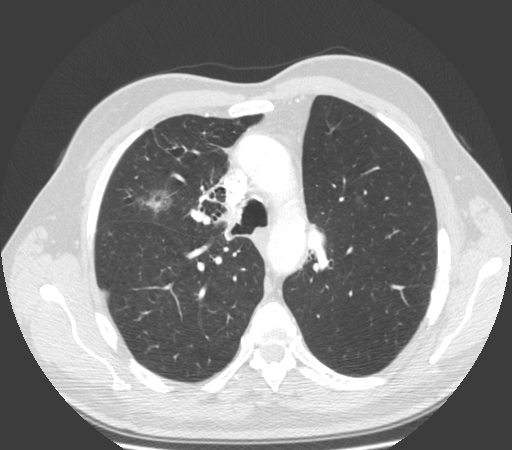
Chest CT with intravenous contrast, an overview slice, then enlarged views.
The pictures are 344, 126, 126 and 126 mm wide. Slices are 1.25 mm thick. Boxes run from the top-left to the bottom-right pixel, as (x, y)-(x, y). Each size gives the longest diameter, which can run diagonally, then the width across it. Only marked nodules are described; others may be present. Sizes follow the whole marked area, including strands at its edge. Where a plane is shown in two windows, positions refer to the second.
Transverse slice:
A subsolid nodule is seen in the right lung, surrounded by aerated lung; it measures about 24 x 16 mm on this slice. Position: (136, 190)-(171, 212).
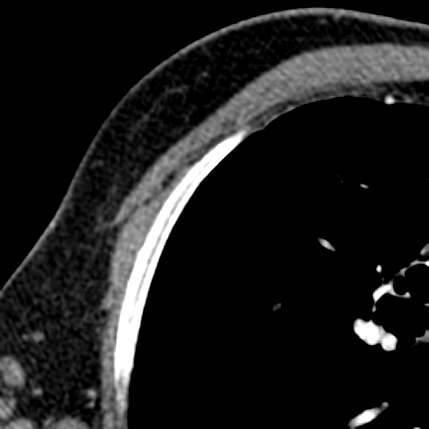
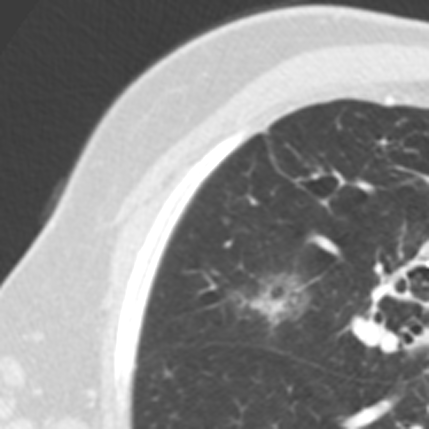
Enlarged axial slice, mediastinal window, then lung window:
The nodule measures about 24 x 16 mm here. Location on the image: (228, 273)-(309, 325).
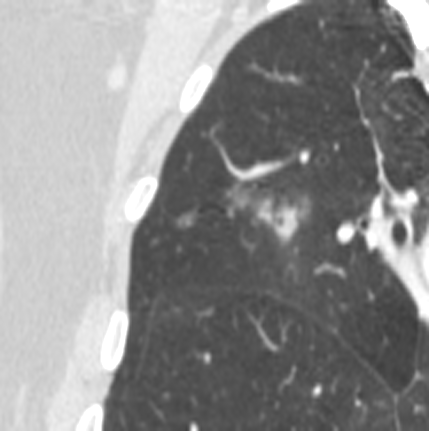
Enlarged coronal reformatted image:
It measures about 24 x 15 mm on this plane. Position: (230, 192)-(310, 242).
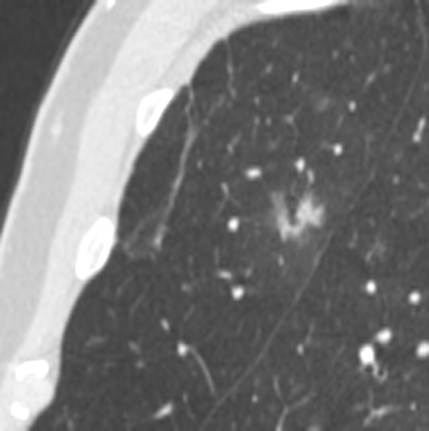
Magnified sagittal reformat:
About 18 x 17 mm here. It lies within (271, 192)-(325, 238).
Impression: Subsolid nodule in the right lung, up to 24 mm on these images.